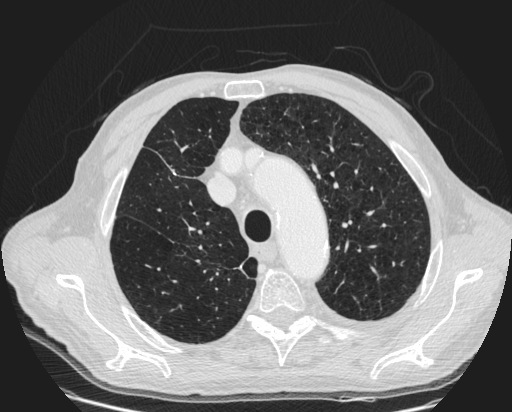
CT of the lungs, contrast-enhanced, seven axial slices from top to bottom, lung window settings.
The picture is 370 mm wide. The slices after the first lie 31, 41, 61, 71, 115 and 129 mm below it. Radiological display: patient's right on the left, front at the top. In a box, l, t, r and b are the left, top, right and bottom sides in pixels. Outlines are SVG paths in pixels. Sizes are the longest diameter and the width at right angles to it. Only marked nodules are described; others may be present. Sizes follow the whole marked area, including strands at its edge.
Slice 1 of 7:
No nodule is recorded at this level.
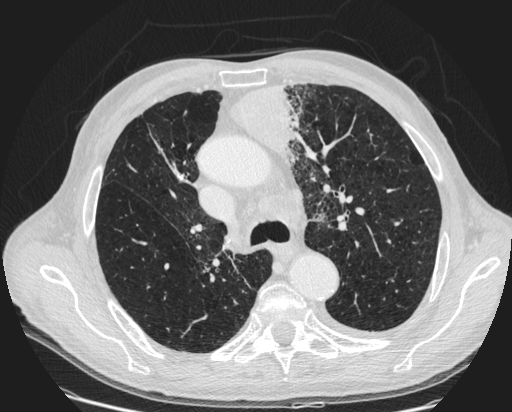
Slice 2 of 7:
This slice shows a solid lung mass of about 61 x 47 mm in the lung, anteriorly. Outline: M241 97L230 109L229 120L289 164L290 154L294 162L292 152L285 150L294 137L290 119L295 114L289 115L284 86Z.
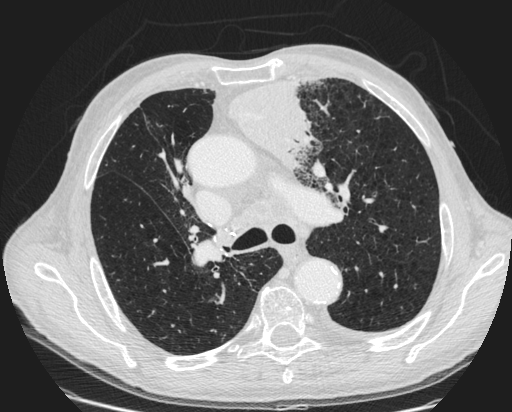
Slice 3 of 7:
An irregularly shaped solid lung mass is seen in the lung, anterior; it measures about 77 x 67 mm on this slice. Its outline runs through M328 76L264 83L234 95L228 113L247 138L296 170L298 164L290 154L301 146L310 147L304 133L309 123L296 98L297 82L313 84Z.
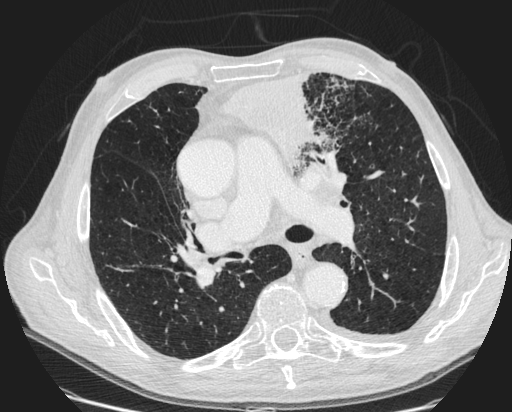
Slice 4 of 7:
There is an irregularly shaped solid lung mass in the lung, anterior, measuring about 76 x 73 mm. It is dense throughout, with no ground-glass part. Its edge follows M312 73L247 85L220 110L275 138L293 172L300 164L295 160L298 147L307 140H320L311 133L312 120L303 107L301 85Z.
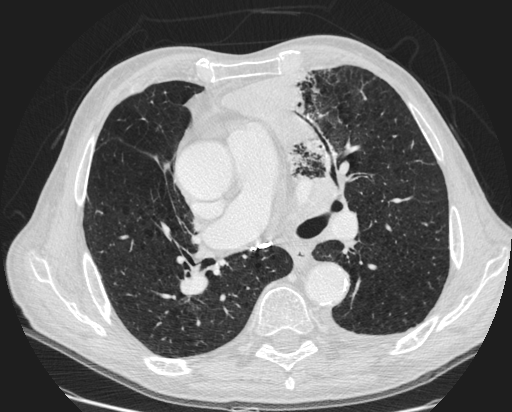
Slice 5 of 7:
This slice shows a solid lung mass of about 92 x 66 mm in the lung, anterior. Position: l=223, t=72, r=328, b=172.
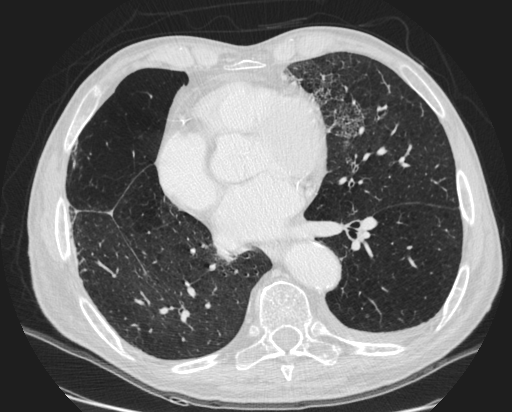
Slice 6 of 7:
No nodule is recorded at this level.
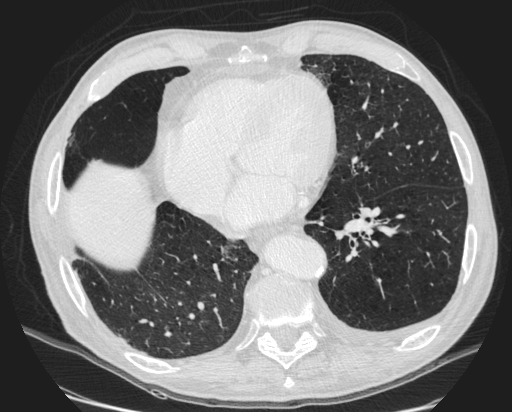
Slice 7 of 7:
No marked nodule on this slice.
Impression: Solid lung mass, up to 92 mm on these images.